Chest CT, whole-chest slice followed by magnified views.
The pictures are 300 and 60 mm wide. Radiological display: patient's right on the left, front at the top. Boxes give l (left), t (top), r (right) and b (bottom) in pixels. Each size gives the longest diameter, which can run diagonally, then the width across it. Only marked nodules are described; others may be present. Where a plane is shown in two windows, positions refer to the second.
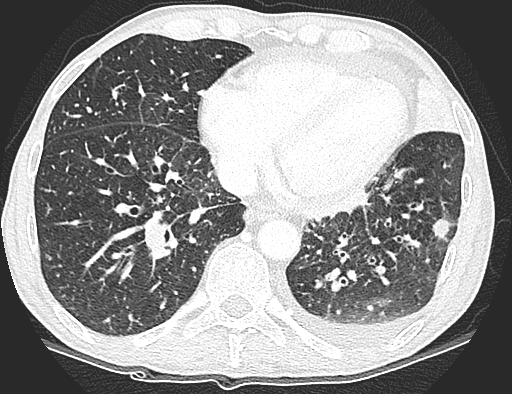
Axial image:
This slice shows a solid nodule of about 12 x 9 mm in the left lung, close to the pleura. It lies within l=433, t=219, r=448, b=238.
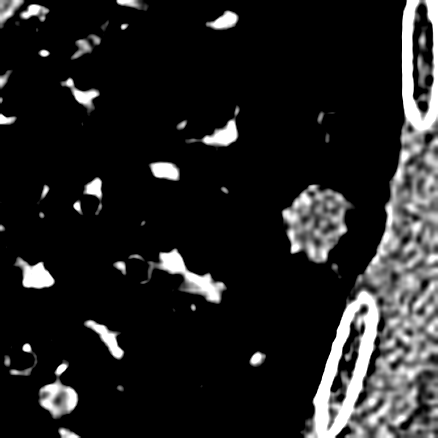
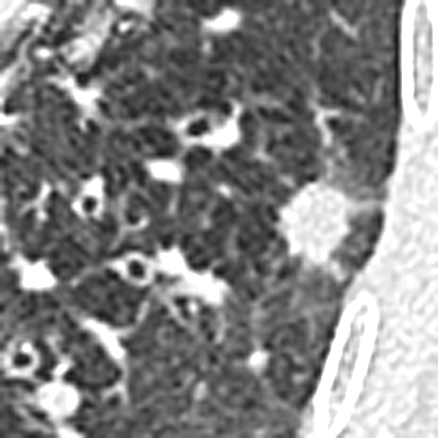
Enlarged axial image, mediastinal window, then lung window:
The nodule measures about 12 x 9 mm here. Its bounding box is l=281, t=183, r=348, b=267.
IMPRESSION: Solid nodule in the left lung, up to 12 mm on these images.